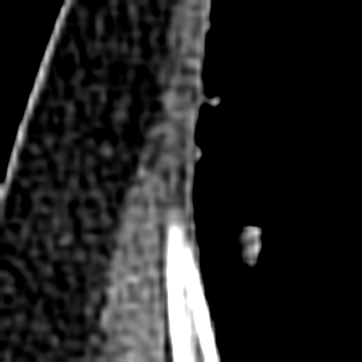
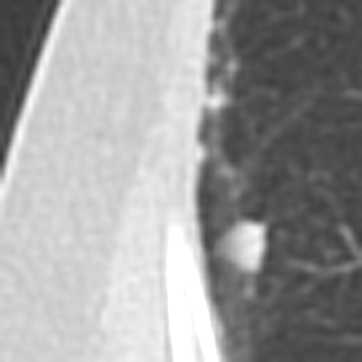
CT of the chest, axial slice, magnified, mediastinal window, then lung window.
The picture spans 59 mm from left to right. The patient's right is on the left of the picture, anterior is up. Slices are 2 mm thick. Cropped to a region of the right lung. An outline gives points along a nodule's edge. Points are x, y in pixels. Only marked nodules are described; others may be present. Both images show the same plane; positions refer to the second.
Findings: Solid lung nodule in the right lung, close to the pleura, about 8 mm. Its edge follows 241,219 225,235 224,252 237,270 257,270 265,252 265,227.
Conclusion: Right lung: solid lung nodule, 8 mm in average diameter.